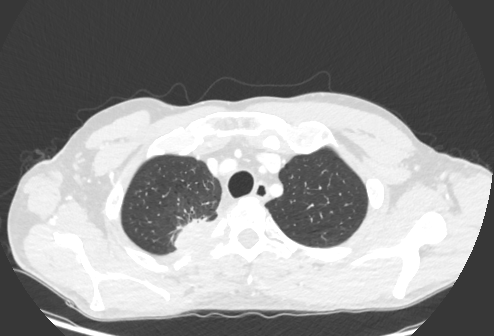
CT of the chest with intravenous contrast, axial slice, lung window (level -600, width 1500 HU).
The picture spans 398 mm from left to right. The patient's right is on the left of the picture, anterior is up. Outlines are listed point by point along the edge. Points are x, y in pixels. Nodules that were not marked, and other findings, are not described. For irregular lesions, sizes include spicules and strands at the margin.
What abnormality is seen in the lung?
There is a solid mass in the right upper zone, posteriorly, measuring about 66 by 29 mm.
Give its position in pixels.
Its edge follows 225,214 218,211 211,223 194,220 176,239 177,249 157,260 173,268 186,256 214,249 221,239 211,235.